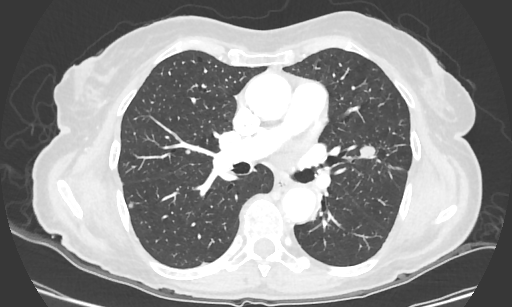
Thoracic CT, contrast-enhanced, axial slice at the level of the middle lung zones, lung window (level -600, width 1500 HU).
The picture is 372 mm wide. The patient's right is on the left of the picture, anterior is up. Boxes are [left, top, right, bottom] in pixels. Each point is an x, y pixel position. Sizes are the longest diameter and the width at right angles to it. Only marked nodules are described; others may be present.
FINDINGS: This slice shows two pulmonary nodules. (1) 0.4 x 0.4 cm lung nodule in the right mid zone, at (131, 205). (2) 1.1 x 0.8 cm solid lung nodule in the left mid lung, within [360, 146, 373, 155].
Summary: Multiple pulmonary nodules in both lungs, up to 1.1 cm here.